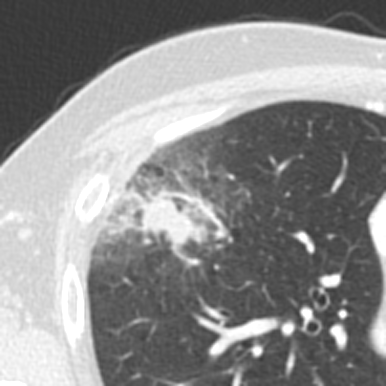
CT of the lungs, series of eight magnified axial images, cranial to caudal, lung window settings.
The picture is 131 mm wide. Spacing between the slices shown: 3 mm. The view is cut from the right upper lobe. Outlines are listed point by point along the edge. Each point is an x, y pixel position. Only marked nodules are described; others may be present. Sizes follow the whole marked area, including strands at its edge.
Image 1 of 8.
This slice shows a solid mass of about 18 x 15 mm in the right upper lobe. Outline: (157, 199) (143, 212) (143, 223) (158, 232) (166, 230) (168, 240) (179, 247) (190, 231) (190, 219) (183, 216) (173, 202).
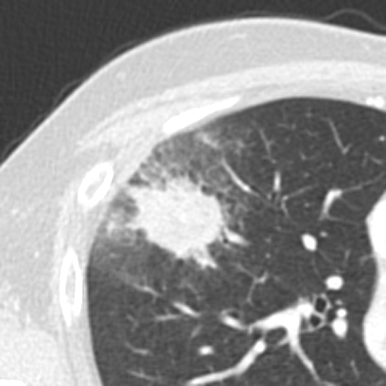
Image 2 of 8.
It measures about 37 x 25 mm on this slice. Its outline runs through (128, 188) (141, 208) (136, 224) (153, 242) (185, 257) (209, 258) (207, 246) (221, 230) (221, 210) (214, 197) (184, 178) (173, 178) (164, 191).
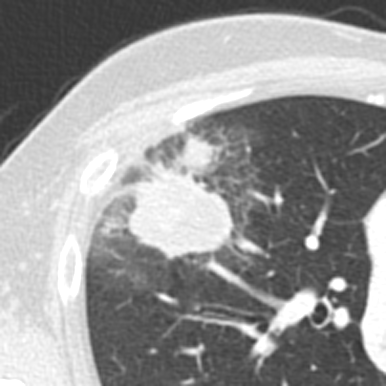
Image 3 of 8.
The mass measures about 42 x 34 mm here. Its edge follows (194, 139) (183, 160) (185, 176) (155, 167) (136, 188) (132, 229) (139, 240) (173, 259) (216, 249) (232, 225) (223, 199) (190, 181) (192, 173) (204, 171) (213, 160) (211, 150).
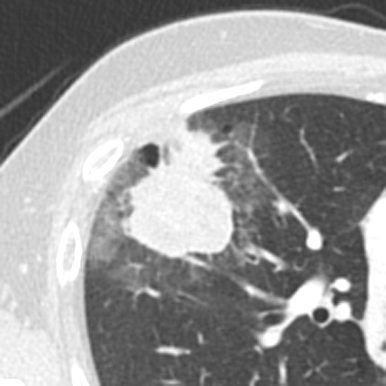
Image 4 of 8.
The mass measures about 43 x 36 mm here. Outline: (197, 132) (182, 133) (168, 164) (152, 170) (132, 190) (132, 233) (167, 255) (218, 251) (230, 235) (226, 199) (214, 184) (218, 179) (213, 173) (221, 164) (215, 158) (219, 147).
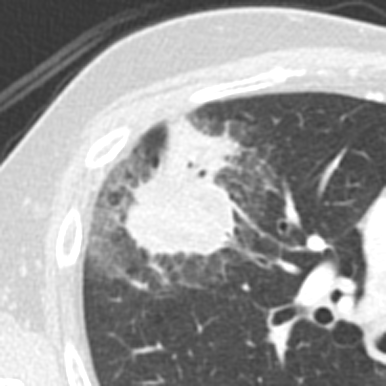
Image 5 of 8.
At this level it is about 48 x 45 mm. It is dense throughout, with no ground-glass part. Its outline runs through (176, 120) (168, 151) (137, 191) (124, 225) (156, 253) (210, 253) (234, 229) (232, 204) (213, 177) (240, 147) (226, 134) (204, 136).
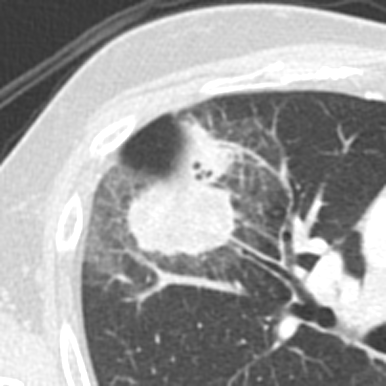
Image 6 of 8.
About 48 x 36 mm here. Outline: (235, 145) (191, 127) (195, 143) (182, 183) (153, 187) (130, 206) (140, 247) (196, 254) (231, 238) (229, 193) (207, 183) (232, 159) (233, 151) (218, 145).
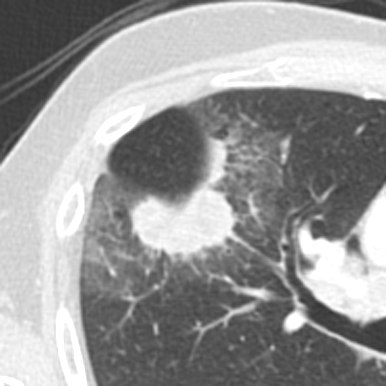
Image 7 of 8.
At this level it is about 43 x 32 mm. Its edge follows (219, 141) (212, 147) (205, 186) (182, 209) (153, 197) (134, 209) (134, 226) (149, 246) (191, 253) (230, 231) (232, 213) (226, 199) (211, 189) (225, 175) (226, 153).
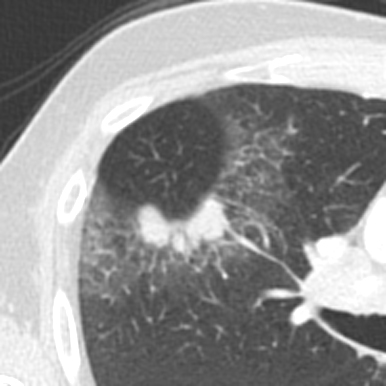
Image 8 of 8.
The mass measures about 32 x 19 mm here. Its edge follows (230, 224) (223, 204) (211, 200) (188, 224) (148, 206) (138, 214) (145, 240) (165, 244) (180, 230) (172, 244) (182, 252) (188, 236) (198, 246) (202, 238) (217, 240).
Summary: Solid mass in the right upper lobe, up to 48 mm on these images.